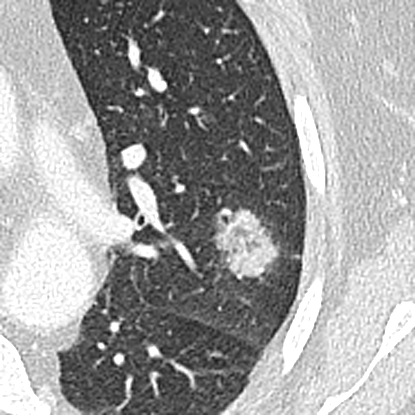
Thoracic CT, targeted transverse slice, lung window.
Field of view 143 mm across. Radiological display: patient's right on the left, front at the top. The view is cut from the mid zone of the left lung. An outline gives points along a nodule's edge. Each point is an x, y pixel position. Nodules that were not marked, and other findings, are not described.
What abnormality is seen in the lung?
Solid mass in the mid zone of the left lung, about 2.6 x 2.0 cm. It is larger on the slices below.
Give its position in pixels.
Its outline runs through (220, 212) (214, 225) (212, 248) (221, 267) (236, 281) (257, 279) (265, 265) (279, 255) (272, 238) (249, 210) (239, 208) (233, 214).